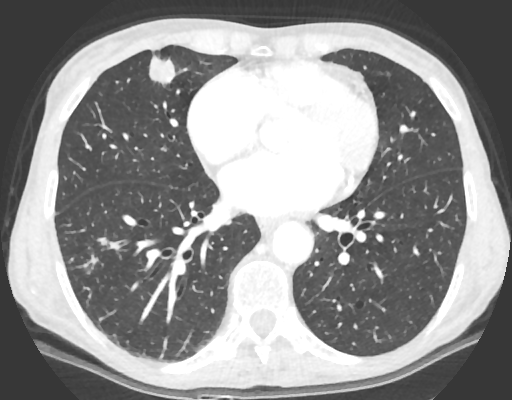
Chest CT, contrast-enhanced, transverse slice, lung window.
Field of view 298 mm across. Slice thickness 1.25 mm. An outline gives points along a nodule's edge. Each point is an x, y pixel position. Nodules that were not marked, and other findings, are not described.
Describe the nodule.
This slice shows a solid nodule of about 17 by 15 mm in the right lung, anterior, peripheral.
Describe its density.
It is of uniform soft-tissue density and hides the vessels within it.
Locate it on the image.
Its edge follows 153,58 150,69 151,77 162,82 169,81 174,75 173,67 170,61 168,60 162,62 155,57.